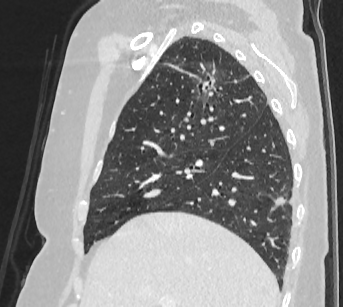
Thoracic CT, contrast-enhanced, sagittal reconstruction, lung window settings.
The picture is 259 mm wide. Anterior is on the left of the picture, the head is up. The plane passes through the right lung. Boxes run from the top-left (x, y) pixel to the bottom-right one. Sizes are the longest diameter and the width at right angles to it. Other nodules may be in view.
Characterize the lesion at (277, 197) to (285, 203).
Solid nodule in the right lower lobe, posterior, about 7 mm.